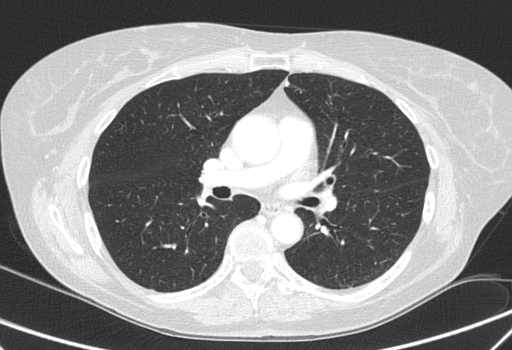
CT of the lungs, series of six axial images, cranial to caudal, lung window.
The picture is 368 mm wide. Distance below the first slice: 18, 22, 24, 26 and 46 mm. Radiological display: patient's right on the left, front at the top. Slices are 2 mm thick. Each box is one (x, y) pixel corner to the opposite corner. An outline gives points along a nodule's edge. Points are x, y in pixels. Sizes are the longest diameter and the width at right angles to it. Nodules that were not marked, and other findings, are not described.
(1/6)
No nodule is recorded at this level.
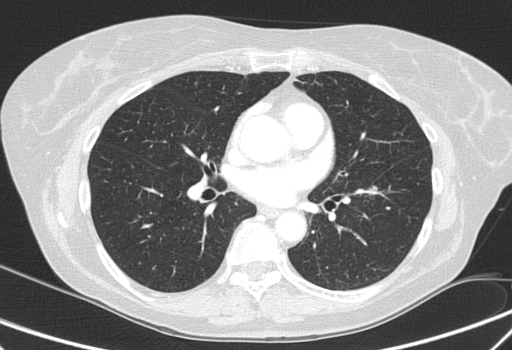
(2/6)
This slice shows a solid nodule of about 0.7 x 0.6 cm in the left lung. This slice passes near its upper edge. It lies within (369, 186) to (377, 194).
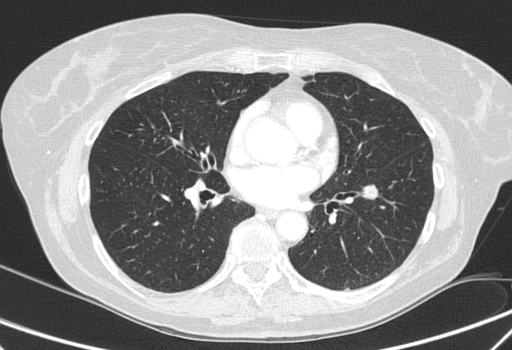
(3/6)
It measures about 1.3 x 1.2 cm on this slice. This is its widest level. Outline: 364,187 362,194 363,197 375,200 378,195 377,188 374,185.
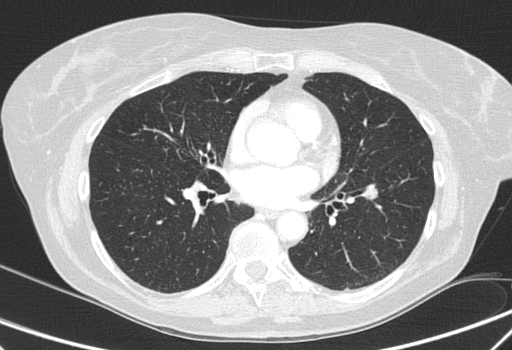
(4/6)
About 1.1 x 1.0 cm here. Outline: 371,186 363,193 363,195 368,199 375,199 377,197 377,190 375,186.
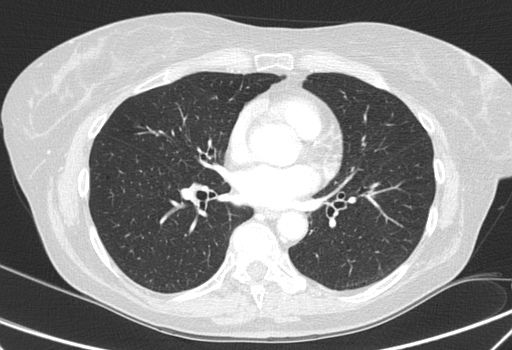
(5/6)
The nodule measures about 0.6 x 0.5 cm here. It is larger on the slices above. Position: (368, 189) to (375, 198).
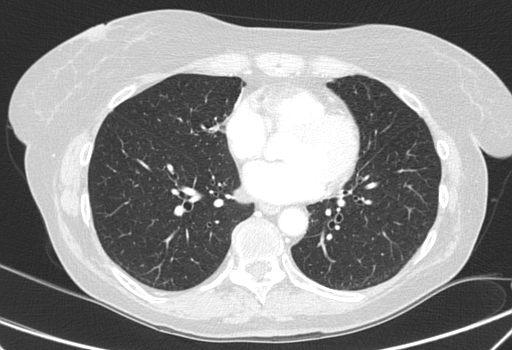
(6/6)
No nodule is recorded at this level.
Summary: Solid nodule in the left lung. It has a volume of about 630 mm³ and a craniocaudal extent of 10 mm.